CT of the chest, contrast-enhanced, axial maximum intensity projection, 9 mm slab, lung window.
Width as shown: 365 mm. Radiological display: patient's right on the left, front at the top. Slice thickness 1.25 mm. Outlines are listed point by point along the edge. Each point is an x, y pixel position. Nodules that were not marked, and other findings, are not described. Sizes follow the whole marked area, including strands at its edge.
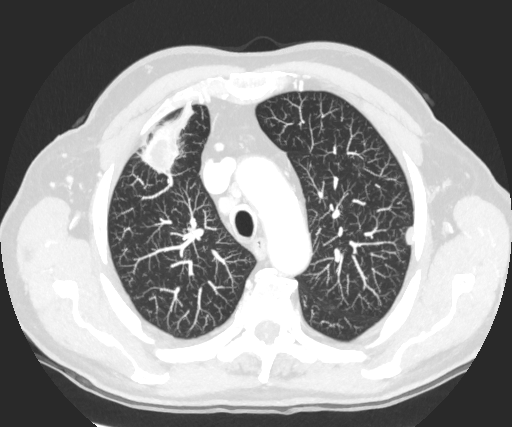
- Findings: Irregularly shaped solid mass in the right upper lobe, anterior, about 58 by 24 mm.
- Position: Its outline runs through (194, 99) (186, 100) (183, 114) (175, 123) (156, 132) (143, 158) (148, 164) (167, 175) (171, 175) (169, 168) (178, 154) (176, 142) (179, 139) (179, 132) (193, 113) (190, 103).
- Impression: 58 mm solid mass in the right upper lobe.